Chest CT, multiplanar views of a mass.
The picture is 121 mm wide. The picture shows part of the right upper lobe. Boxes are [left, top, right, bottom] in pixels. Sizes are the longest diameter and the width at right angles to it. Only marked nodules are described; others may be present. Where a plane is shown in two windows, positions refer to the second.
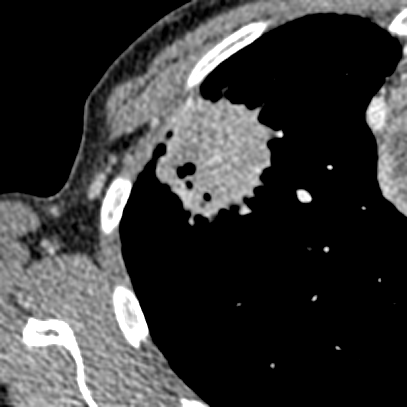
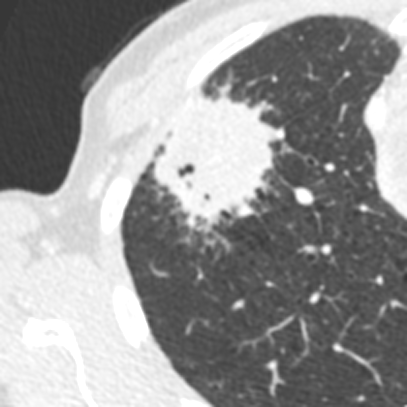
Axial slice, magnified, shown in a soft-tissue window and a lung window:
This slice shows a solid mass of about 40 x 36 mm in the right upper lobe, in contact with the chest wall pleura. Location on the image: [157, 89, 272, 218].
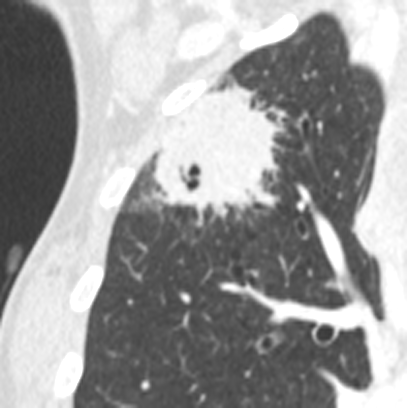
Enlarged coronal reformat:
At this level it is about 39 x 34 mm. Position: [157, 91, 274, 215].
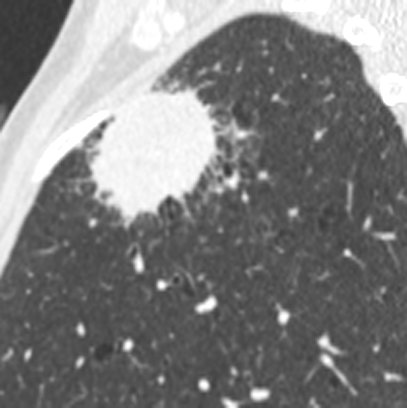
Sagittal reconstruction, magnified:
At this level it is about 42 x 32 mm. Position: [93, 94, 215, 215].
Summary: Solid mass in the right upper lobe. It measures 40 x 36 mm on its widest slice and 38 mm from top to bottom, volume about 22 mL. A lung mass over 3 cm is treated as cancer until proven otherwise and usually needs PET/CT and tissue sampling.